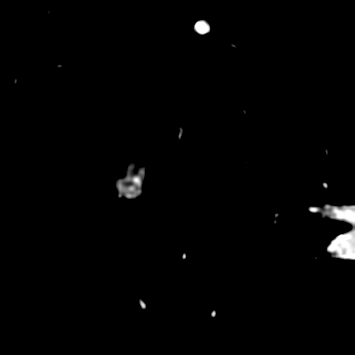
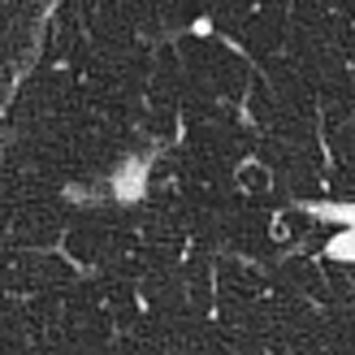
Thoracic CT, enlarged axial image, mediastinal window, then lung window.
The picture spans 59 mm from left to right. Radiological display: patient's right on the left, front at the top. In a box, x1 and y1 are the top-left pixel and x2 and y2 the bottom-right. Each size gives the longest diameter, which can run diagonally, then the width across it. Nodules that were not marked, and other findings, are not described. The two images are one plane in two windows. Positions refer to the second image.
Findings: There is a part-solid nodule in the lung, surrounded by aerated lung, measuring about 1.3 x 0.7 cm. A solid component lies within ground-glass opacity. Its solid component is about 7 mm across. It looks smaller on the mediastinal window, where the ground-glass part disappears. Location on the image: x1=108 y1=139 x2=168 y2=207.
Summary: 1.3 cm part-solid nodule in the lung.